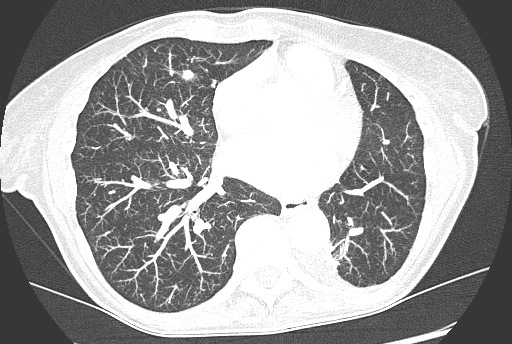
CT of the lungs with intravenous contrast, axial MIP over 9 mm, lung window (level -600, width 1500 HU).
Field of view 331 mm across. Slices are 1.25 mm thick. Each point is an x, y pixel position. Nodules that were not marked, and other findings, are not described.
There is a solid nodule in the right lung, anterior, measuring about 9 x 7 mm. Location on the image: (188, 74).